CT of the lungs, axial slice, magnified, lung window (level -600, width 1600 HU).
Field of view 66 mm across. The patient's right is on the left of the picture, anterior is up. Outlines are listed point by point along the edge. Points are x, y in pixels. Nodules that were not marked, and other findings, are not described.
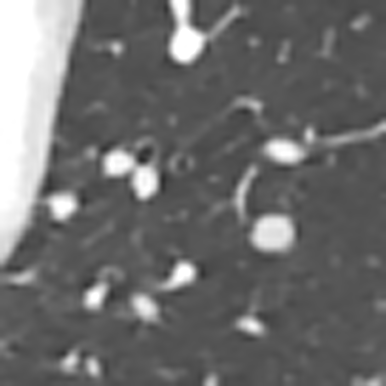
A solid nodule is seen in the lung; it measures about 7 by 5 mm on this slice. Its edge follows 256,235 266,249 284,249 294,240 294,230 282,221 269,222.